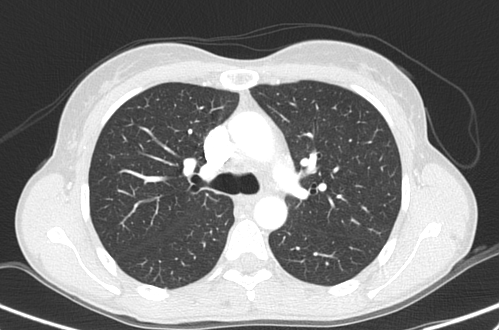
Chest CT, contrast-enhanced, series of four axial images, cranial to caudal, lung window settings.
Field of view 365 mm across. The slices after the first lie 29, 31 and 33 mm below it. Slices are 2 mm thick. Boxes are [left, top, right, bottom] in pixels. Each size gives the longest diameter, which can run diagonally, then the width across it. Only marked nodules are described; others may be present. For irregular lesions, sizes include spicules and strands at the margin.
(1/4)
No nodule is recorded at this level.
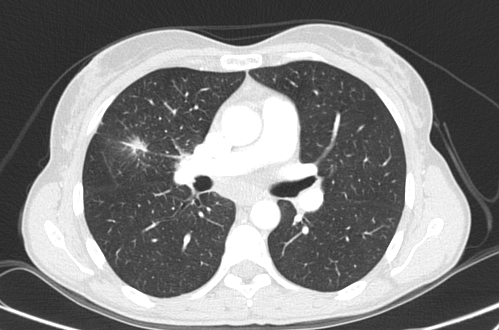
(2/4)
This slice shows a solid lung mass of about 1.9 x 1.3 cm in the mid zone of the right lung. Location on the image: [123, 137, 147, 153].
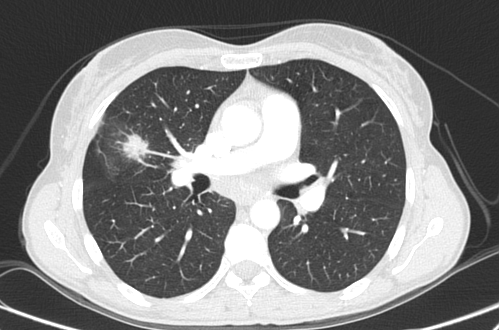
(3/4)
It measures about 2.1 x 1.9 cm on this slice. It lies within [123, 133, 148, 160].
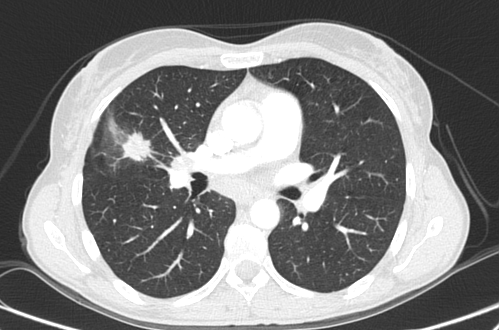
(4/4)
The lung mass measures about 2.2 x 2.0 cm here. Its bounding box is [123, 133, 150, 160].
Conclusion: Solid lung mass in the mid zone of the right lung, up to 2.2 cm on these images.